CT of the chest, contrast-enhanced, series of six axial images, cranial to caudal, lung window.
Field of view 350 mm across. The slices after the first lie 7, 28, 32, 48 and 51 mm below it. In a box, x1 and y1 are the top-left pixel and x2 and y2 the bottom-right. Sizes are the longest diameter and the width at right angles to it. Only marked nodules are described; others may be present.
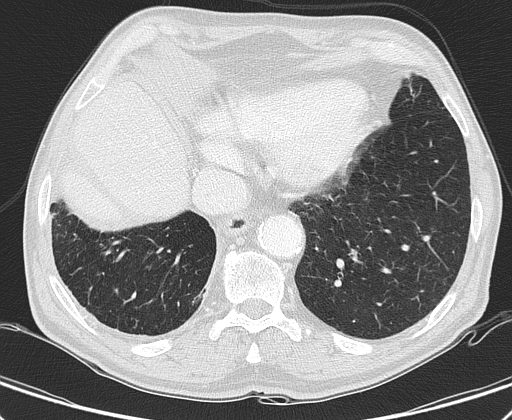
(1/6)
No nodule is recorded at this level.
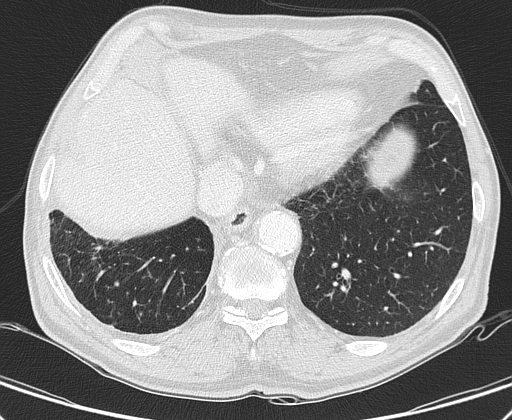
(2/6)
No nodule is recorded at this level.
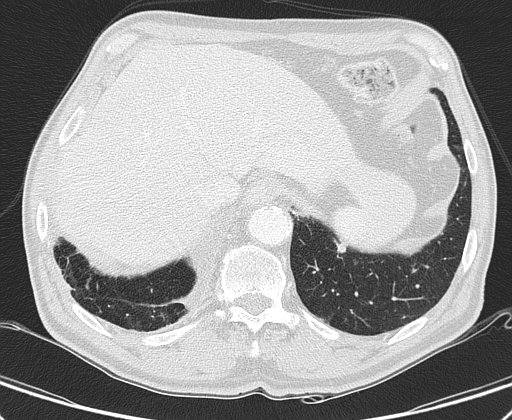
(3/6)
An irregularly shaped solid nodule is seen in the basal zone of the left lung; it measures about 13 by 10 mm on this slice. It lies within x1=334 y1=239 x2=348 y2=254.
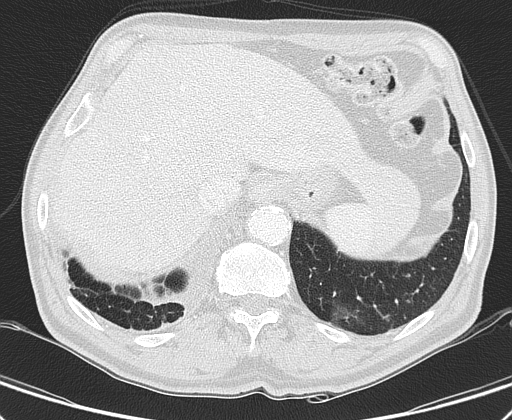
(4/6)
Solid nodule in the left basal zone, about 5 by 3 mm. Location on the image: x1=334 y1=247 x2=340 y2=252.
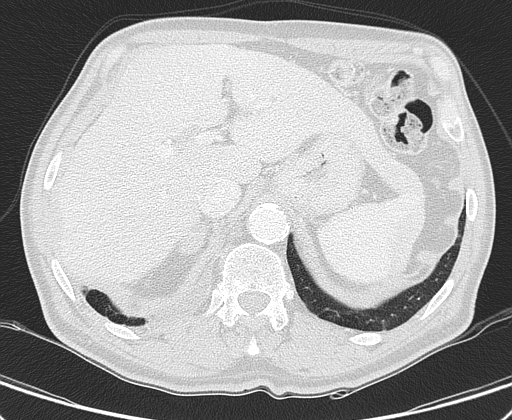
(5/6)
No nodule is recorded at this level.
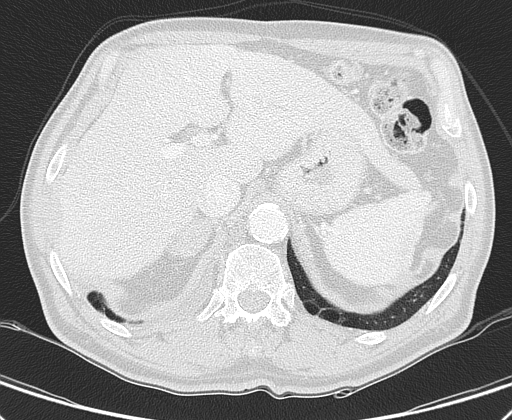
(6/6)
No nodule is recorded at this level.
Conclusion: Solid nodule in the basal zone of the left lung, up to 13 mm on these images.